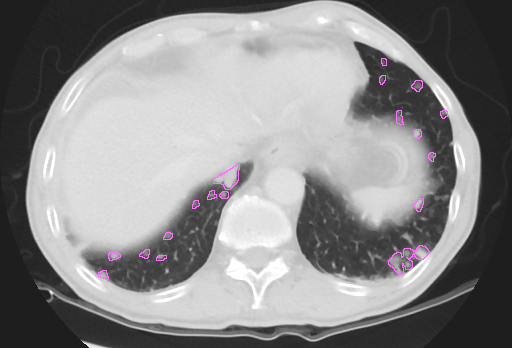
CT of the lungs with intravenous contrast, axial slice, lung window.
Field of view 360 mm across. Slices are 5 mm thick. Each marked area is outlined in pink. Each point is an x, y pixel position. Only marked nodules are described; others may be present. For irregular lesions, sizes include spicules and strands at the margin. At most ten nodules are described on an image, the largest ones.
This slice shows many nodules. (1) Pulmonary nodule, 6 mm, in the lower zone of the right lung, posteriorly, in contact with the chest wall pleura, at (103, 274). (2) 7 by 5 mm pulmonary nodule in the right lower lung, posterior, at (112, 255). (3) 6 by 4 mm pulmonary nodule in the right lower zone, at (145, 254). (4) Pulmonary nodule, 5 mm, in the right lower lung, at (224, 195). (5) Pulmonary nodule, 21 by 12 mm, in the lower zone of the right lung, at (230, 178). (6) 9 by 4 mm pulmonary nodule in the left lower lung, at (399, 118). (7) Cluster of touching nodules or irregular nodule, 29 by 16 mm, in the left lower lobe, posterior, at (396, 261). (8) 7 mm pulmonary nodule in the left lower lung, anteriorly, at (418, 84). (9) Pulmonary nodule, 6 mm, in the left lower lung, at (417, 133). (10) 8 by 4 mm pulmonary nodule in the left lower lung, at (418, 205).